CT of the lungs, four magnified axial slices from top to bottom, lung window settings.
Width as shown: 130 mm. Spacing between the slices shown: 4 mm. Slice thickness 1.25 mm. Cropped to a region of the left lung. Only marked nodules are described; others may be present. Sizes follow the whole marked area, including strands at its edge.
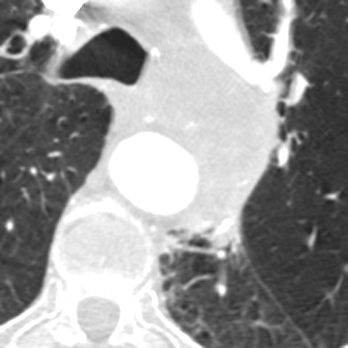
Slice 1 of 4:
An irregular solid mass is seen in the left lung, abutting the mediastinal or hilar structures; it measures about 67 by 43 mm on this slice. It is of uniform soft-tissue density and hides the vessels within it.
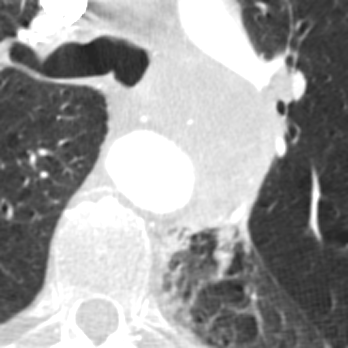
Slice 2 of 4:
At this level it is about 63 by 43 mm.
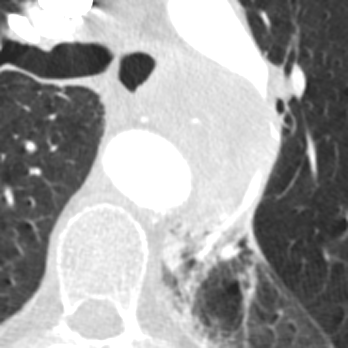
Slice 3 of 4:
About 64 by 46 mm here.
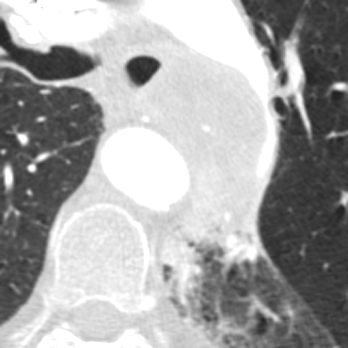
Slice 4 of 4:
At this level it is about 60 by 38 mm.
Conclusion: Solid mass in the left lung, up to 67 mm on these images. A lung mass over 3 cm is treated as cancer until proven otherwise and usually needs PET/CT and tissue sampling.